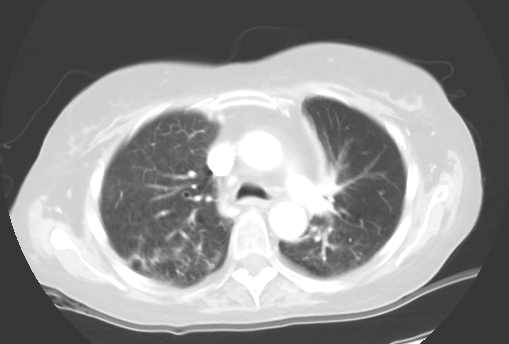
Chest CT with intravenous contrast, axial image, lung window (level -600, width 1500 HU).
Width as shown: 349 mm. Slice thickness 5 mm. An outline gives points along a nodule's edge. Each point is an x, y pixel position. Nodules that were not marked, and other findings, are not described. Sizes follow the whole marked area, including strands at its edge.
- Findings: There is an elongated opacity in the left lung, measuring about 51 by 12 mm.
- Position: 302,118 302,124 316,149 318,157 319,180 324,187 327,187 334,180 334,172 333,170 330,173 327,171 323,151 318,139 306,119.